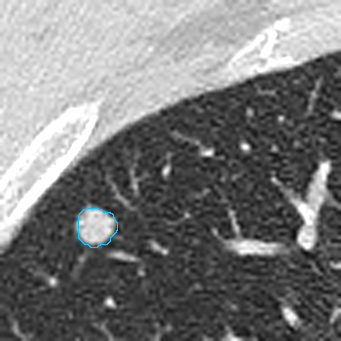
Thoracic CT, targeted transverse slice, lung window (level -450, width 1500 HU).
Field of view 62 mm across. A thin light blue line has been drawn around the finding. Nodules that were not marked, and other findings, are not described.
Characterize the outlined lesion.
A solid nodule is seen in the lung, peripheral; it measures about 0.7 x 0.7 cm on this slice.